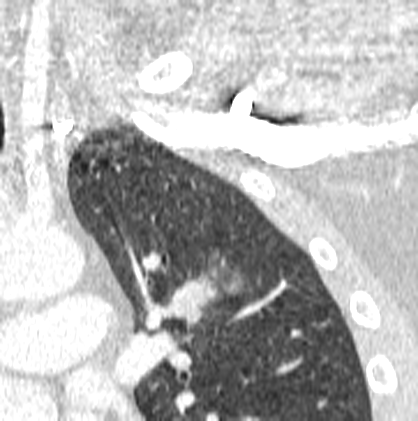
Chest CT, coronal reformat, magnified, lung window settings.
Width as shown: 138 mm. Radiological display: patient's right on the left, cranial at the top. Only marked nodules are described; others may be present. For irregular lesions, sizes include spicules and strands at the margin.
There is a lobulated or irregular solid nodule in the lung, measuring about 26 x 14 mm. It is dense throughout, with no ground-glass part.